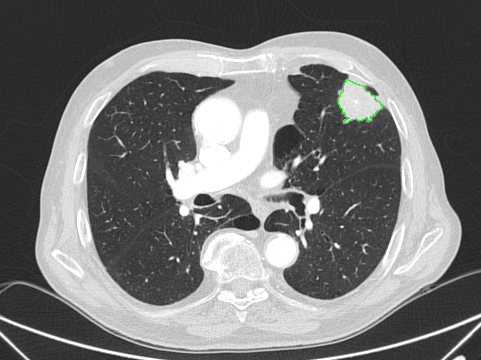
CT of the chest with intravenous contrast, axial slice, lung window settings.
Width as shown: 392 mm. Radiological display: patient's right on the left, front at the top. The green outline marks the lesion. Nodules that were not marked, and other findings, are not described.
An irregular solid mass is seen in the left lung, anterior; it measures about 37 x 33 mm on this slice. It is dense throughout, with no ground-glass part.